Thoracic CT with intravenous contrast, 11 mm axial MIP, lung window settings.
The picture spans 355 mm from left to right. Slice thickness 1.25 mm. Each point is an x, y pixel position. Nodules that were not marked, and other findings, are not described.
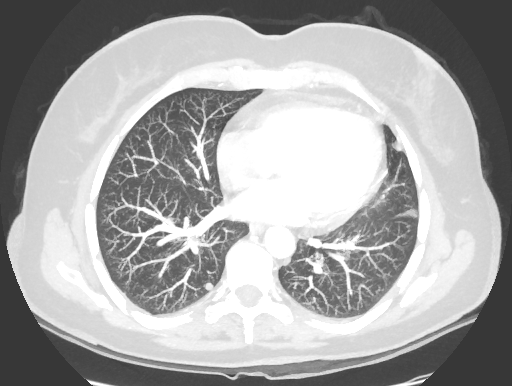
This projection shows a nodule of about 6 mm in the right lower lung, posteriorly. It lies at (209, 286).